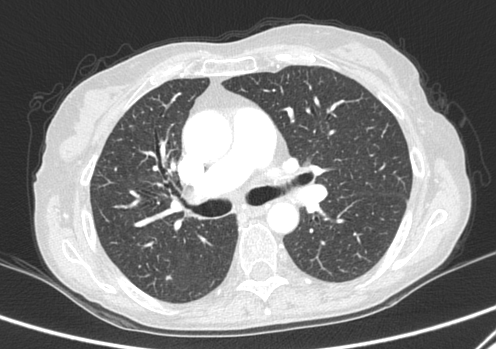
Chest CT, an overview slice, then enlarged views.
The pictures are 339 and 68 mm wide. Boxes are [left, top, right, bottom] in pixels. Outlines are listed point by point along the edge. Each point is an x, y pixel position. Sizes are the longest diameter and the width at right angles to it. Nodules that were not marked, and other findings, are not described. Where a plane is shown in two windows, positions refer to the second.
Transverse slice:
There is a lung nodule in the right mid lung, posteriorly, measuring about 5 mm. Position: [166, 275, 172, 280].
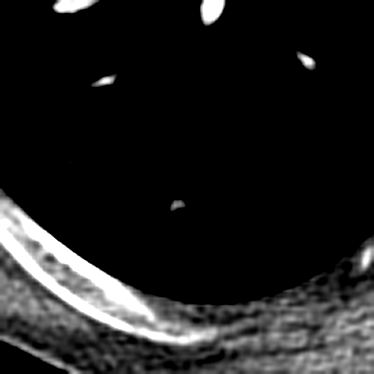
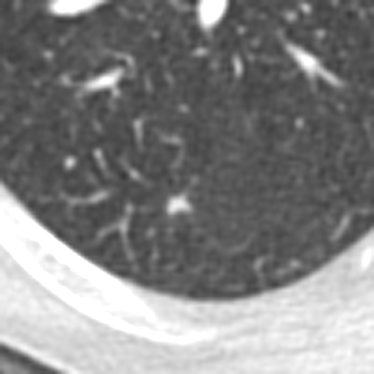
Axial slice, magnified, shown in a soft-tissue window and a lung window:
There is a lung nodule in the mid zone of the right lung, measuring about 5 mm. Its outline runs through 168,201 171,216 193,211 189,199 181,195.
IMPRESSION: Lung nodule in the mid zone of the right lung. It has a volume of about 39 mm³ and a craniocaudal extent of 3 mm.